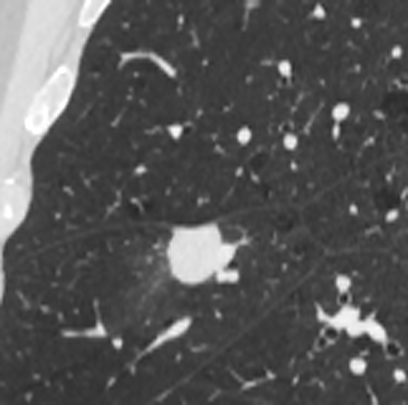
Thoracic CT, targeted sagittal reformat, lung window settings.
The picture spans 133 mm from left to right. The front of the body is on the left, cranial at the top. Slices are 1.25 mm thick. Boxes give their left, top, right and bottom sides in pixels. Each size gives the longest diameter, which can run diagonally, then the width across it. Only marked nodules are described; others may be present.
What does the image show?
This plane shows a solid nodule of about 23 by 19 mm in the lung.
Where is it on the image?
Position: left=166, top=222, right=226, bottom=286.